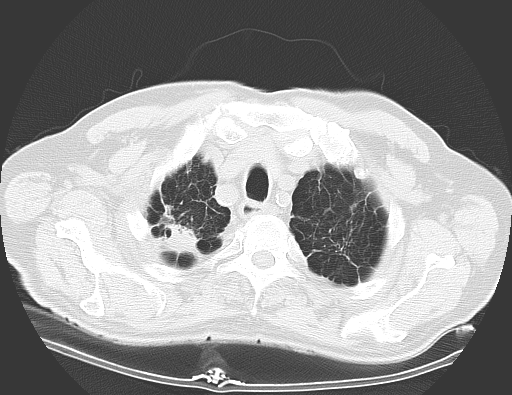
CT of the chest, axial image, lung window settings.
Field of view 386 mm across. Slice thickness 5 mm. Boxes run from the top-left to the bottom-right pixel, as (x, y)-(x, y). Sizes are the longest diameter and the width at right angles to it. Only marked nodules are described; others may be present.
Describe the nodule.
There is a solid mass in the right upper lobe, surrounded by aerated lung, measuring about 34 x 28 mm.
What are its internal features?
It is of uniform soft-tissue density and hides the vessels within it.
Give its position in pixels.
Its bounding box is (160, 224)-(199, 256).